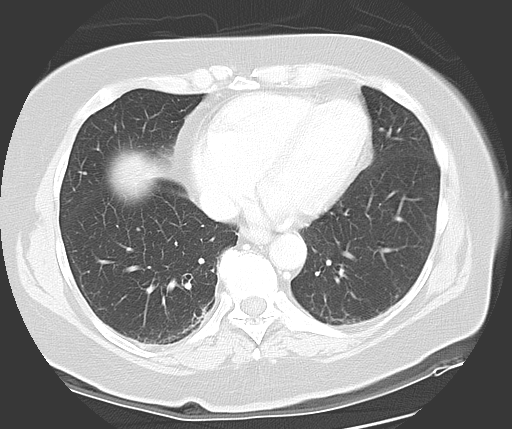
Thoracic CT with intravenous contrast, axial image, lung window (level -600, width 1500 HU).
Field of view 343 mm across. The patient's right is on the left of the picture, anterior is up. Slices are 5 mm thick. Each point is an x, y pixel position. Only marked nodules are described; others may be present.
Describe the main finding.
A nodule is seen in the lower zone of the left lung, posterior, abutting the pleura; it measures about 3 mm on this slice.
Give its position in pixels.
Position: (397, 296).